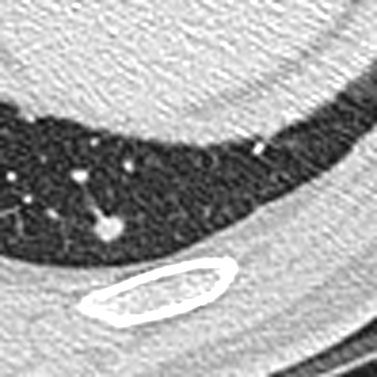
Chest CT, targeted transverse slice, lung window.
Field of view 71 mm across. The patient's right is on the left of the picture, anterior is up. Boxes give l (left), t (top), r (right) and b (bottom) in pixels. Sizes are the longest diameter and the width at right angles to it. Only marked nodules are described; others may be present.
- Findings: This slice shows a solid nodule of about 5 mm in the lung.
- Position: l=99, t=221, r=125, b=243.